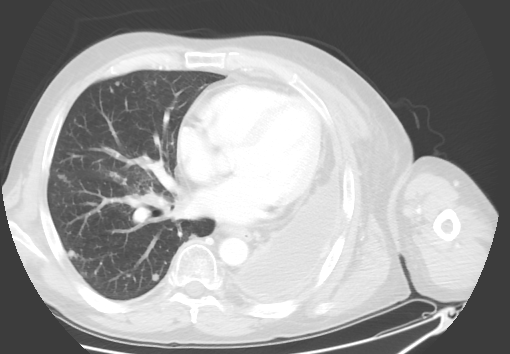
CT of the chest, axial image, lung window (level -600, width 1600 HU).
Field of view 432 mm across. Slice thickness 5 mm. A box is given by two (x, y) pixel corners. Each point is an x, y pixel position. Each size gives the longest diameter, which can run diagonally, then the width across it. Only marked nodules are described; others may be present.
FINDINGS: Three nodules are seen on this slice. (1) Nodule, 8 mm, in the right lung, posteriorly, in contact with the chest wall pleura, within (68, 250)-(75, 258). (2) 4 mm nodule in the right lung, anterior, subpleural, at (118, 83). (3) 6 mm nodule, posteriorly, within (153, 275)-(159, 280).
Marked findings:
Multiple pulmonary nodules, up to 8 mm here.